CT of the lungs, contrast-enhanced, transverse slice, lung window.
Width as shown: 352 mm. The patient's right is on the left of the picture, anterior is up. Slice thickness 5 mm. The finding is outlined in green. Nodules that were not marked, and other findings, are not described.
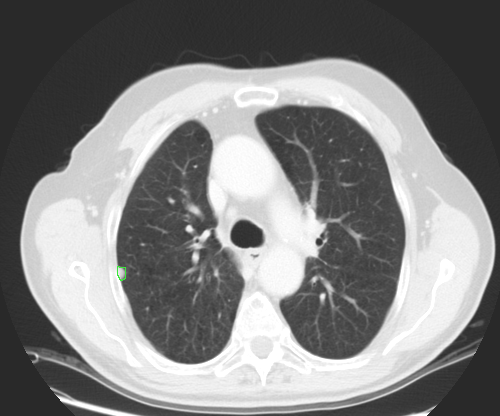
- Findings: An ovoid nodule is seen in the upper zone of the right lung, in contact with the chest wall pleura; it measures about 0.9 x 0.5 cm on this slice.
- Impression: 0.9 cm nodule in the right upper lung.